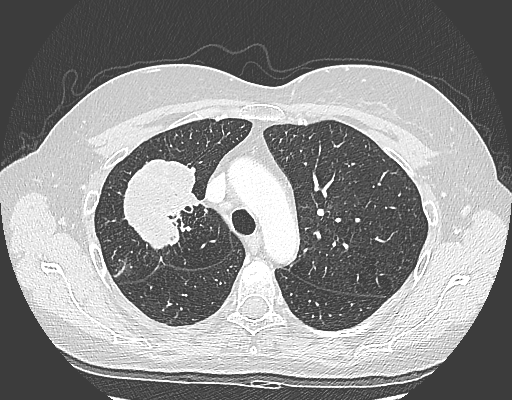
CT of the lungs, axial image, lung window (level -600, width 1600 HU).
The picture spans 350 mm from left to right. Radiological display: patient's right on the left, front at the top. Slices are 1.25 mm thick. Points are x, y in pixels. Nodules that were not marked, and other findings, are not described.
FINDINGS: A solid mass is seen in the right lung; it measures about 6.2 x 5.0 cm on this slice. It is of uniform soft-tissue density and hides the vessels within it. Location on the image: (162, 188).